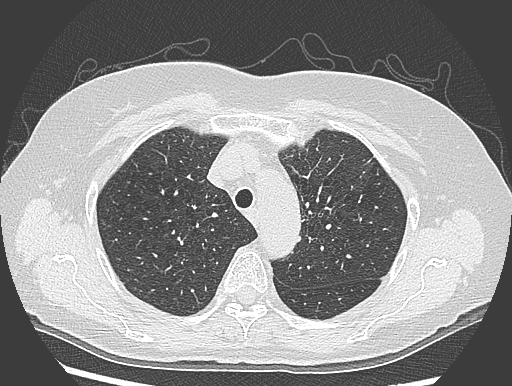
Chest CT, series of four axial images, cranial to caudal, lung window settings.
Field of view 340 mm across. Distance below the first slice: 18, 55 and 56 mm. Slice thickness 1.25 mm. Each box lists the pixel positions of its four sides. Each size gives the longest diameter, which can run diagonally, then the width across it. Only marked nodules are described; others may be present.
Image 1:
No marked nodule on this slice.
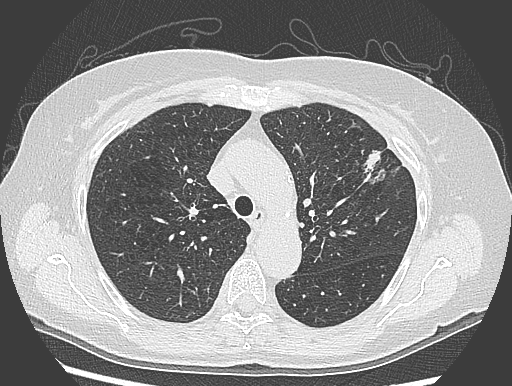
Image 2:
There is a solid mass in the left upper lobe, measuring about 16 by 7 mm. Location on the image: left=368, top=150, right=380, bottom=170.
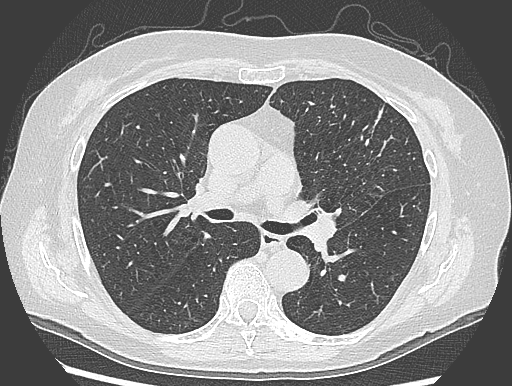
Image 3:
No marked nodule on this slice.
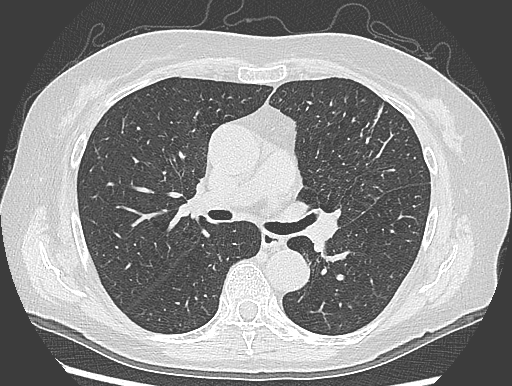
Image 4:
No nodule is recorded at this level.
Summary: Mass in the left upper lobe, up to 16 mm on these images.